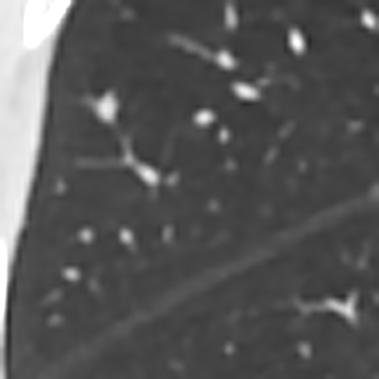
Chest CT, axial slice, magnified, lung window.
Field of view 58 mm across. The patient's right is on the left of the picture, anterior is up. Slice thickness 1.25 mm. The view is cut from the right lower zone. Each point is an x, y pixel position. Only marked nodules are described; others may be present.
On this image: This slice shows a lung nodule of about 5 mm in the right lower zone, peripheral. Location on the image: (110, 109).